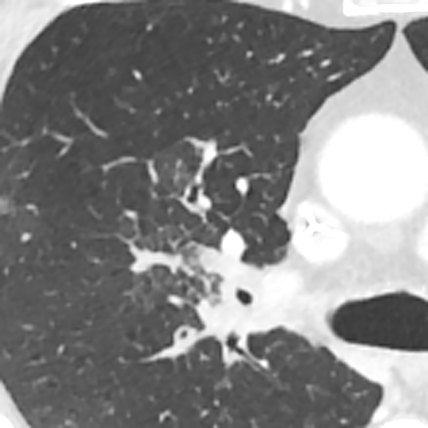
Chest CT, series of six magnified axial images, cranial to caudal, lung window (level -600, width 1500 HU).
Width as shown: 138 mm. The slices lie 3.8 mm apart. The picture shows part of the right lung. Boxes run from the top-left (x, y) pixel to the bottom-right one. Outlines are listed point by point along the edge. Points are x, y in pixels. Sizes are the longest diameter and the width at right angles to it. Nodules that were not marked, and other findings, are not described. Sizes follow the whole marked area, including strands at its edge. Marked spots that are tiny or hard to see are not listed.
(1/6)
There is a solid pulmonary nodule in the right lung, measuring about 2.9 x 2.6 cm. Position: (203, 257) to (273, 335).
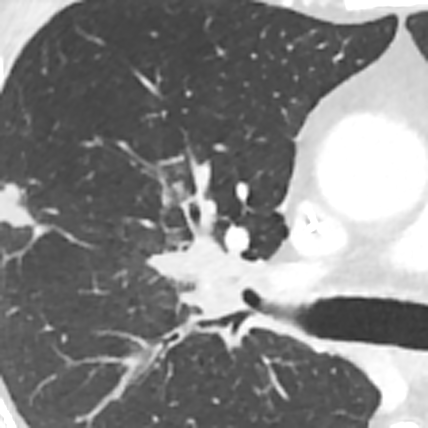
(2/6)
There is a solid mass in the right lung, measuring about 3.8 x 2.4 cm. Location on the image: (154, 236) to (264, 316).
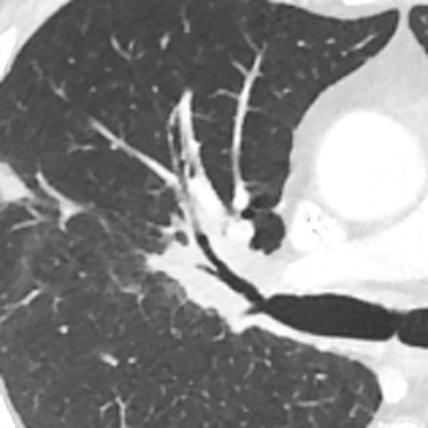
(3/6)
This slice shows at least two lesions. (1) Solid mass, 3.4 x 1.5 cm, in the right lung, outline 155,258 155,267 177,278 195,302 212,305 237,323 247,300 200,272 196,266 206,262 194,242. (2) Solid mass, 3.3 x 1.2 cm, in the right lung, outline 201,209 201,224 212,243 233,261 239,272 258,286 266,286 278,277 274,260 253,252 233,232 227,236 221,233 226,221 221,209 212,213.
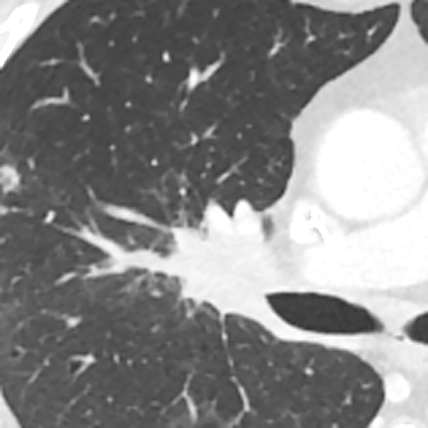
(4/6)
Solid mass in the right lung, about 5.3 x 2.9 cm. It lies within (126, 230) to (288, 329).
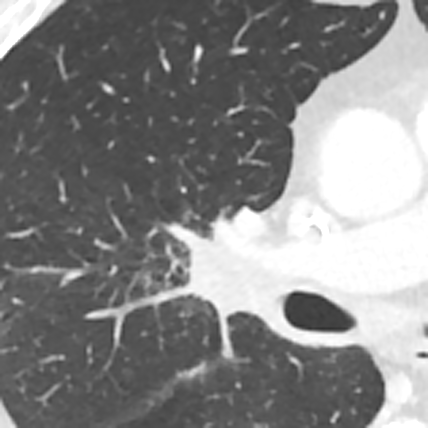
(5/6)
There is a solid mass in the right lung, measuring about 3.6 x 2.2 cm. Location on the image: (188, 239) to (282, 319).
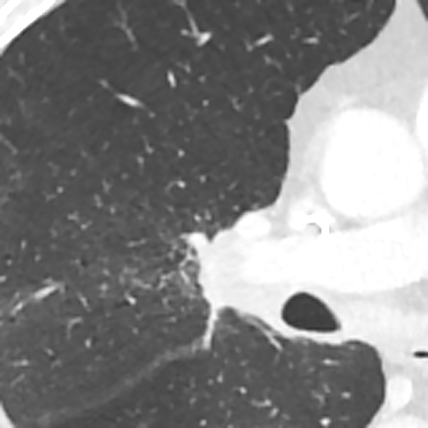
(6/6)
This slice shows a solid mass of about 3.1 x 2.0 cm in the right lung. Position: (200, 236) to (281, 319).
Summary: These slices show multiple lesions in the right lung.